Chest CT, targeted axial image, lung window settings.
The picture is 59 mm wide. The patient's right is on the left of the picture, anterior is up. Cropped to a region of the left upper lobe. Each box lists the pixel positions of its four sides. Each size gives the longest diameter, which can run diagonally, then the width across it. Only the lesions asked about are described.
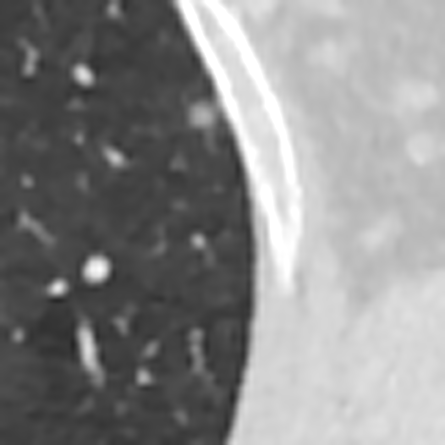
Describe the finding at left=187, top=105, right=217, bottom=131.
Nodule in the left upper lobe, about 4 mm.